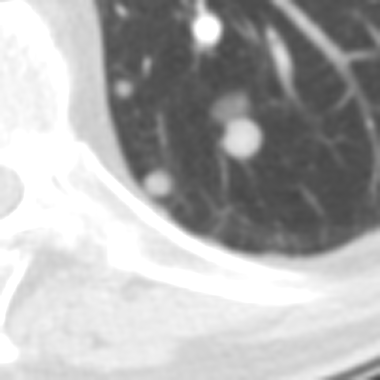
CT of the chest, transverse slice, magnified, lung window settings.
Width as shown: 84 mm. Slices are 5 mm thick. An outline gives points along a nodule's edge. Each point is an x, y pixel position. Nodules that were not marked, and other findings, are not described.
Description: There are three pulmonary nodules on this slice. (1) Nodule, 5 mm, outline 113,81 117,96 128,97 134,92 130,80. (2) 8 mm nodule, outline 156,166 143,183 143,193 152,202 167,202 176,192 176,176. (3) 16 x 10 mm nodule, away from the chest wall, outline 236,90 218,104 218,117 225,125 218,150 236,161 245,161 262,148 262,125 251,117 251,96.
Conclusion: Multiple pulmonary nodules, up to 16 mm here.